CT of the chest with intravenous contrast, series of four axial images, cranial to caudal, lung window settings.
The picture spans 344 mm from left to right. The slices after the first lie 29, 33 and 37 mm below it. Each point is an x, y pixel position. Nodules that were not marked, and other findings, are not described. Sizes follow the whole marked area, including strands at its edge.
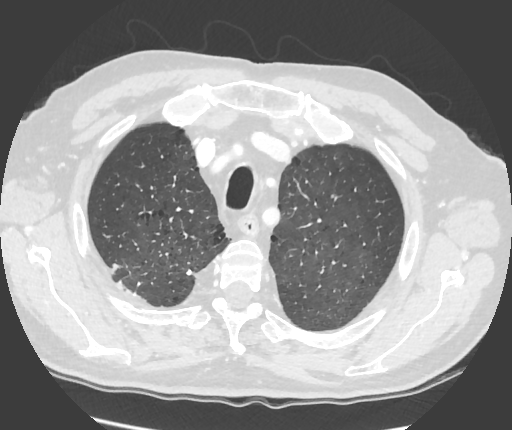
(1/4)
No nodule is marked on this slice.
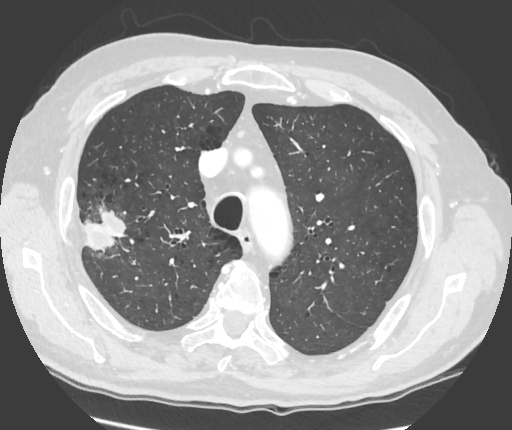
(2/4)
There is a solid mass in the right upper lobe, measuring about 37 x 30 mm. It is larger on the slices below. It lies at (99, 236).
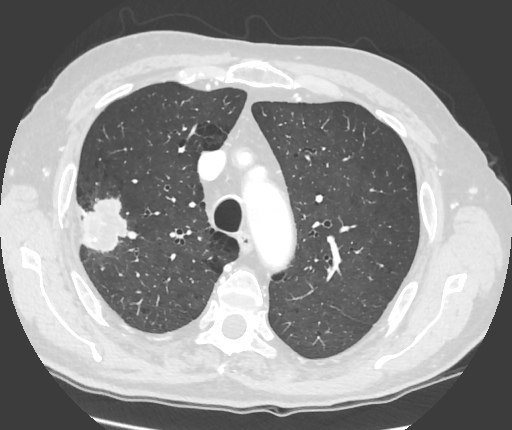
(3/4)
The mass measures about 40 x 32 mm here. It lies at (102, 227).
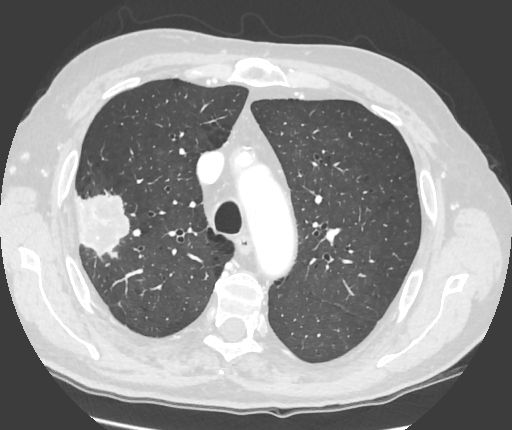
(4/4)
At this level it is about 52 x 40 mm. It is dense throughout, with no ground-glass part. Position: (102, 222).
IMPRESSION: Solid mass in the right upper lobe, up to 52 mm on these images.